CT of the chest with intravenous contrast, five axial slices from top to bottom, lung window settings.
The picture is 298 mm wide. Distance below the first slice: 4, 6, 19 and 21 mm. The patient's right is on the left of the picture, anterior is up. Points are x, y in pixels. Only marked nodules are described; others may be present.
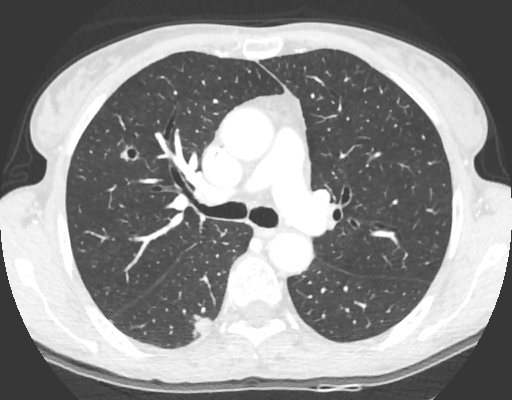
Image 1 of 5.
Solid lung nodule in the right lung, posterior, about 1.1 x 1.0 cm. It is dense throughout, with no ground-glass part. Position: (203, 326).
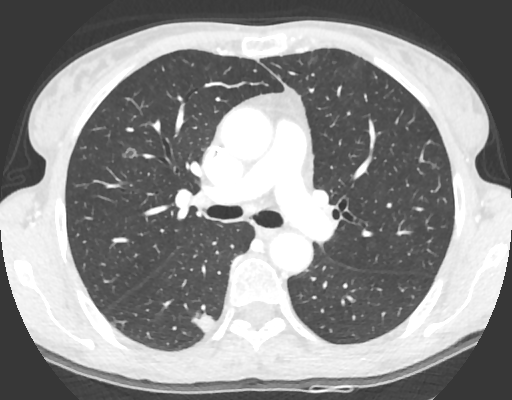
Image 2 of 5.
Solid lung nodule in the right lung, posteriorly, about 1.3 x 1.0 cm. Location on the image: (206, 323).
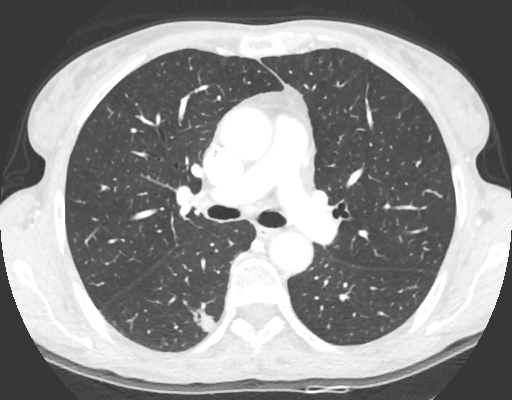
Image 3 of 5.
Solid lung nodule in the right lung, posteriorly, about 1.1 x 1.0 cm. Position: (207, 323).
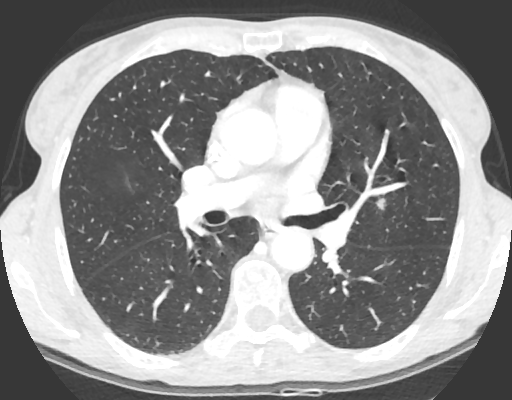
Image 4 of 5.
This slice shows a lung nodule of about 0.7 x 0.6 cm in the left mid lung, surrounded by aerated lung. It lies at (381, 202).
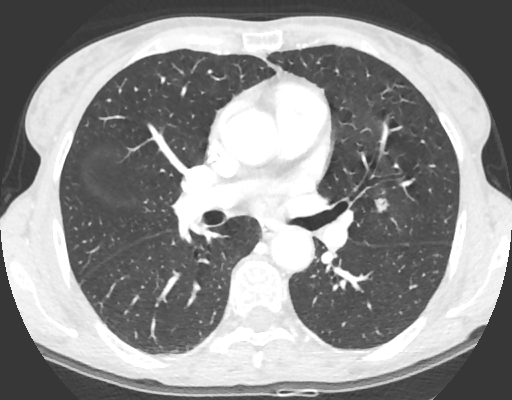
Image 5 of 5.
This slice shows a lung nodule of about 0.8 x 0.7 cm in the left mid lung, away from the chest wall. Location on the image: (381, 204).
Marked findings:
These slices show multiple nodules in both lungs.